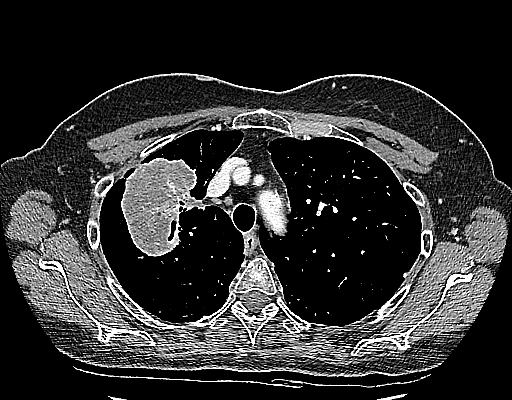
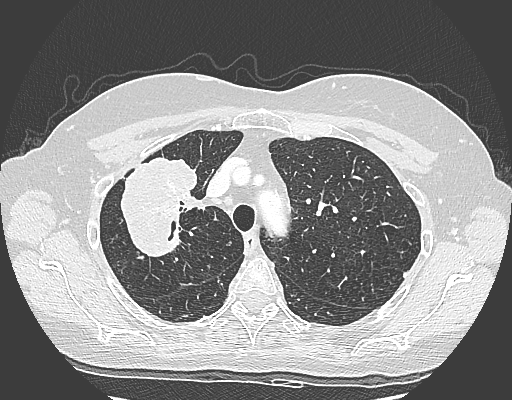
Thoracic CT, contrast-enhanced, axial image, shown in a soft-tissue window and a lung window.
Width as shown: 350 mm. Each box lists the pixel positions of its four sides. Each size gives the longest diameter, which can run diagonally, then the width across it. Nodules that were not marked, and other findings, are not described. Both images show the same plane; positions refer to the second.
Findings: This slice shows a solid mass of about 70 by 58 mm in the right lung. On the soft-tissue window it remains visible, about 60 HU. Location on the image: left=121, top=158, right=204, bottom=257.
IMPRESSION: 70 mm solid mass in the right lung.